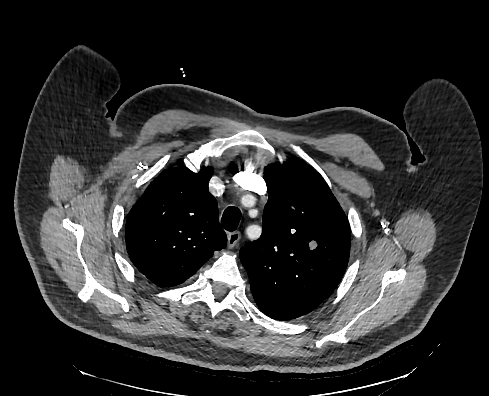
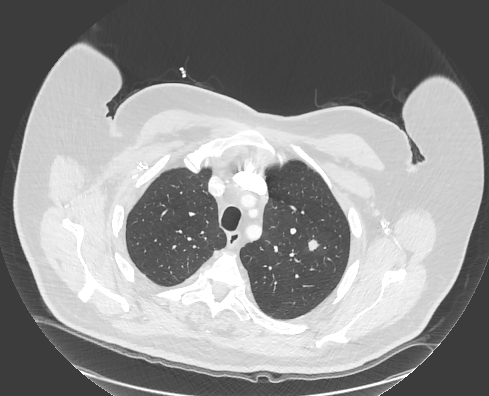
CT of the chest, axial image at the level of the upper lung zones, shown in a soft-tissue window and a lung window.
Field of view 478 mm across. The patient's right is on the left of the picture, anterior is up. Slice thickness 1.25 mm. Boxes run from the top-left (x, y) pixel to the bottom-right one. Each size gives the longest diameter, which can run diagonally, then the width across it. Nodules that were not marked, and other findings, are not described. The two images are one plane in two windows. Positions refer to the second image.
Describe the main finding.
Solid lung nodule in the upper zone of the left lung, away from the chest wall, about 12 by 10 mm.
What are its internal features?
It is of soft-tissue attenuation, about 30 HU.
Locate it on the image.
Position: (309, 240) to (318, 251).